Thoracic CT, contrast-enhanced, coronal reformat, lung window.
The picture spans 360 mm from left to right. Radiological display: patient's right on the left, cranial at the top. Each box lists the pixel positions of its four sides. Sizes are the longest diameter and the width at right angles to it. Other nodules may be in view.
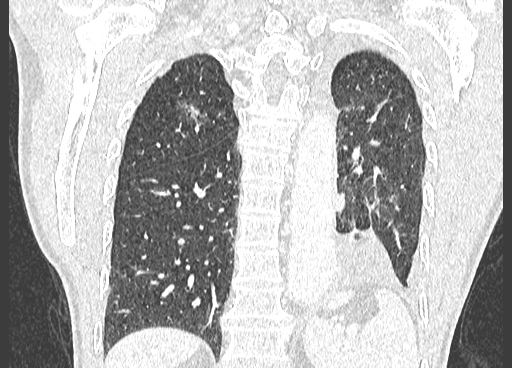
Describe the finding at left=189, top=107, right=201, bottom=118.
Subsolid nodule in the right upper lung, about 11 by 8 mm.